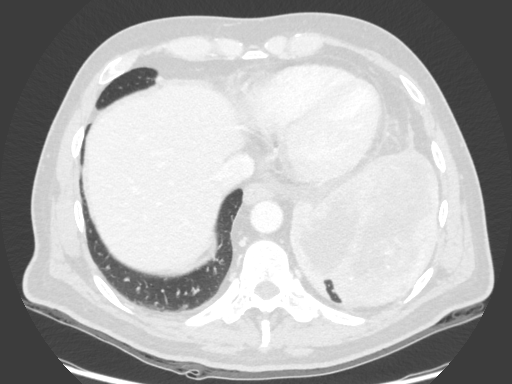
Chest CT, contrast-enhanced, transverse slice, lung window (level -600, width 1600 HU).
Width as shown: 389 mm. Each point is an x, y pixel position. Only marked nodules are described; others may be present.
FINDINGS: A solid lung mass is seen in the left lung, in contact with the chest wall pleura; it measures about 14.7 x 11.1 cm on this slice. It lies at (373, 239).
Summary: Solid lung mass in the left lung, 14.7 cm.